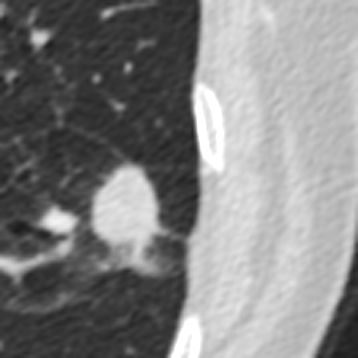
Thoracic CT, magnified axial slice, lung window (level -450, width 1500 HU).
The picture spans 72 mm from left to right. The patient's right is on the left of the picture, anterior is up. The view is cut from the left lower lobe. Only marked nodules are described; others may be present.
FINDINGS: A solid nodule is seen in the left lower lobe, peripheral; it measures about 1.5 x 1.3 cm on this slice. It is dense throughout, with no ground-glass part.
Summary: 1.5 cm solid nodule in the left lower lobe.